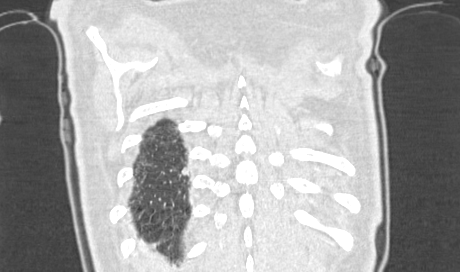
Chest CT, coronal reformat, lung window settings.
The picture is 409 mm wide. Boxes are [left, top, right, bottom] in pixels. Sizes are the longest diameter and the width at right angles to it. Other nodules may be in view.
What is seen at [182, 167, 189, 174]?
Rounded solid nodule in the lower zone of the right lung, about 0.7 x 0.7 cm. It is of uniform soft-tissue density and hides the vessels within it.